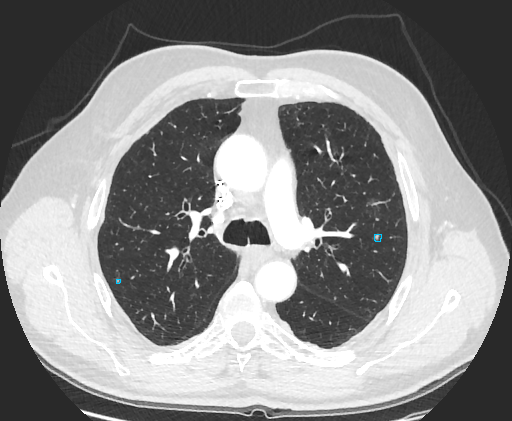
CT of the chest, contrast-enhanced, transverse slice, lung window settings.
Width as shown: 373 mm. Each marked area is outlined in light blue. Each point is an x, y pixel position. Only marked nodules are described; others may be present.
Findings: This slice shows two pulmonary nodules. (1) 3 mm pulmonary nodule in the right lung, posteriorly, at (118, 281). (2) Pulmonary nodule, 5 mm, in the left lung, away from the chest wall, at (377, 237).
IMPRESSION: Two pulmonary nodules, one in each lung, the largest 5 mm on this slice.